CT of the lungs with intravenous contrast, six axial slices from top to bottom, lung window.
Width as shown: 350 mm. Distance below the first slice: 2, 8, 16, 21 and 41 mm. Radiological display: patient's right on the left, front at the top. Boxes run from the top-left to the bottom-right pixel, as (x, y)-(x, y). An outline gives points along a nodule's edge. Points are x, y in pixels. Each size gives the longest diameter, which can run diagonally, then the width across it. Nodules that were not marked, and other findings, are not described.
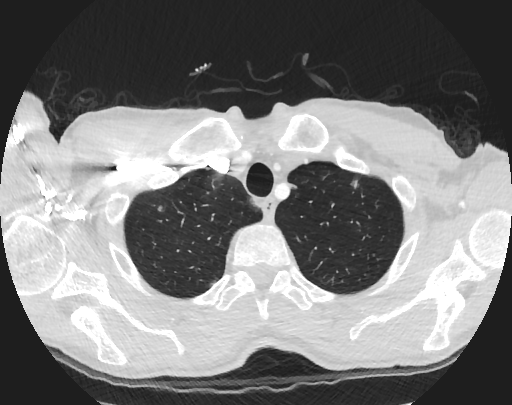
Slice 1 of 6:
Three nodules are seen on this slice. (1) 5 mm nodule in the right upper zone, within (157, 205)-(163, 212). (2) Nodule, 6 by 4 mm, in the left upper zone, anterior, within (289, 182)-(297, 188). (3) 6 mm nodule in the upper zone of the left lung, anterior, close to the pleura, within (350, 179)-(359, 187).
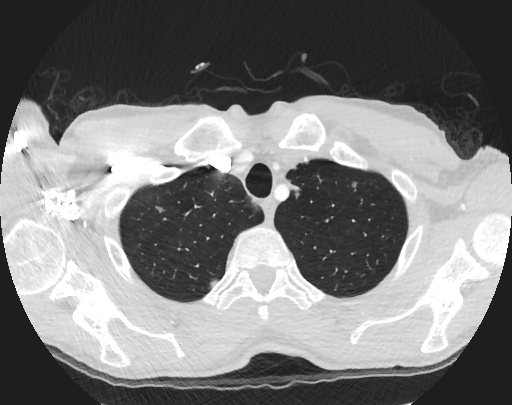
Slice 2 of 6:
There are four pulmonary nodules on this slice. (1) Nodule, 6 by 4 mm, in the upper zone of the right lung, outline (155, 206) (160, 213) (164, 210). (2) Nodule, 7 by 4 mm, in the upper zone of the right lung, posterior, within (210, 280)-(218, 287). (3) Nodule, 5 by 3 mm, in the left upper zone, anteriorly, at (297, 194). (4) 5 mm nodule in the left upper zone, anteriorly, at (354, 185).
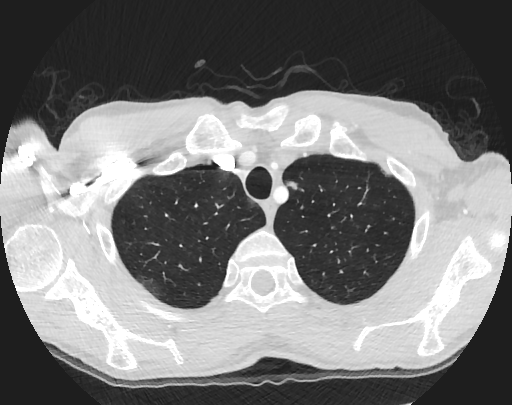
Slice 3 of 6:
A nodule is seen in the left upper zone, anteriorly; it measures about 9 by 5 mm on this slice. Position: (286, 181)-(297, 189).
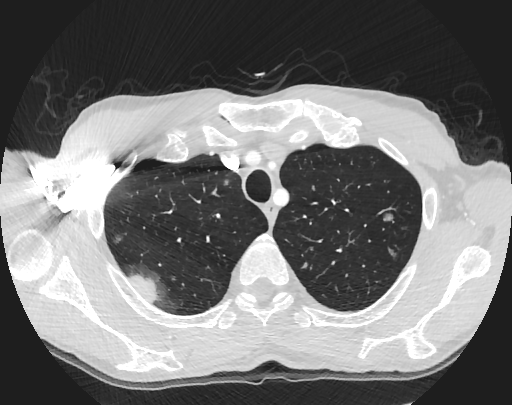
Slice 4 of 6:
Five nodules are seen on this slice. (1) Nodule, 5 mm, in the right upper lung, at (117, 239). (2) 24 by 12 mm part-solid nodule in the right upper lung, posteriorly, within (129, 276)-(157, 302). (3) Nodule, 5 mm, in the upper zone of the right lung, anteriorly, within (223, 180)-(229, 185). (4) 6 by 3 mm nodule in the left upper zone, posteriorly, at (305, 265). (5) Nodule, 7 mm, in the upper zone of the left lung, within (384, 214)-(393, 221).
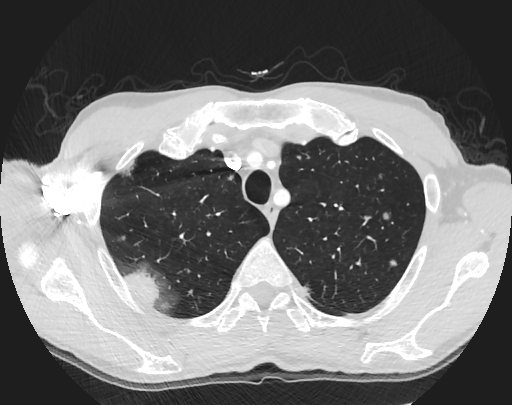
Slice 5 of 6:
Nine lesions are seen on this slice. (1) Nodule, 6 by 4 mm, in the right upper lung, within (118, 235)-(125, 241). (2) Nodule, 15 by 7 mm, in the upper zone of the right lung, anterior, abutting the pleura, within (118, 160)-(135, 177). (3) 32 by 19 mm part-solid mass in the upper zone of the right lung, posteriorly, within (123, 269)-(158, 308). (4) 6 by 4 mm nodule in the right upper zone, anteriorly, within (227, 174)-(234, 180). (5) 3 mm nodule in the upper zone of the left lung, anteriorly, subpleural, at (299, 157). (6) Nodule, 7 by 5 mm, in the upper zone of the left lung, posterior, within (305, 285)-(312, 295). (7) Nodule, 4 mm, in the upper zone of the left lung, anterior, surrounded by aerated lung, at (380, 175). (8) Nodule, 7 mm, in the left upper zone, within (382, 211)-(390, 221). (9) Nodule, 6 mm, in the left upper zone, within (389, 259)-(397, 266).
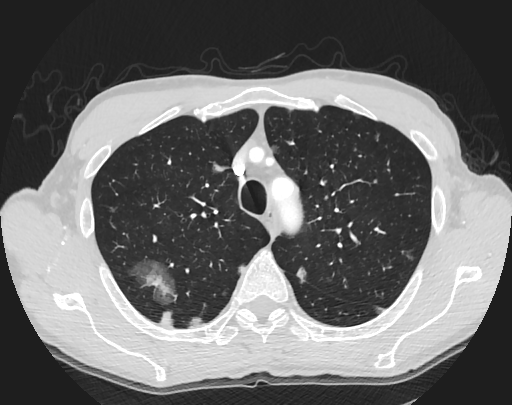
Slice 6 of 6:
This slice shows at least seven lesions. (1) Part-solid mass, 38 by 25 mm, in the right upper lung, posteriorly, within (129, 258)-(177, 304). (2) 14 by 12 mm nodule in the right upper zone, posteriorly, abutting the pleura, within (159, 311)-(177, 328). (3) 12 by 7 mm nodule in the right upper zone, posterior, within (187, 318)-(204, 327). (4) 13 by 7 mm irregular nodule or cluster of touching nodules in the right upper zone, anteriorly, within (212, 161)-(230, 172). (5) 7 by 4 mm nodule in the right upper zone, posteriorly, against the mediastinum or hilum, within (238, 265)-(245, 273). (6) Nodule, 12 by 7 mm, in the left upper zone, posteriorly, within (296, 266)-(306, 283). (7) Nodule, 8 by 6 mm, in the upper zone of the left lung, posteriorly, within (374, 306)-(385, 313).
Impression: These slices show multiple lesions in both lungs.